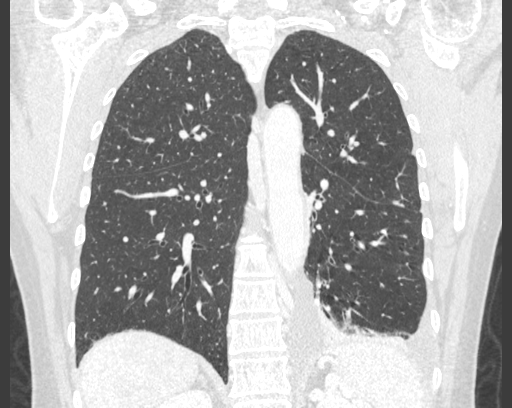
CT of the chest with intravenous contrast, coronal reformatted image, lung window (level -600, width 1600 HU).
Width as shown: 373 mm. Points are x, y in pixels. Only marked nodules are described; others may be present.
This plane shows an irregular nodule or cluster of touching nodules of about 10 x 4 mm in the left lung. Location on the image: (402, 205).